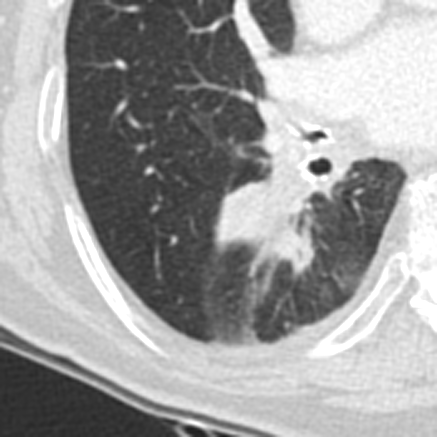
Chest CT, enlarged transverse slice, lung window settings.
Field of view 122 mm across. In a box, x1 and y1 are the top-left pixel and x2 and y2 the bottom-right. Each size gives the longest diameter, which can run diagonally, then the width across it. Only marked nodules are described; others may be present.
This slice shows a solid mass of about 26 x 16 mm in the lung. It lies within x1=221 y1=173 x2=300 y2=241.